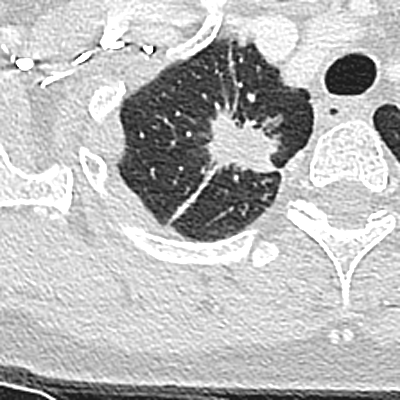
Chest CT, magnified axial slice, lung window settings.
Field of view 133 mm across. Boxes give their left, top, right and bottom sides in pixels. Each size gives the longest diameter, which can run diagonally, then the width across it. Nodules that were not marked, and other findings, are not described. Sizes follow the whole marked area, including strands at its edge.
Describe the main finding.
This slice shows a lobulated or irregular solid nodule of about 27 by 22 mm in the lung.
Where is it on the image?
It lies within left=208, top=111, right=278, bottom=171.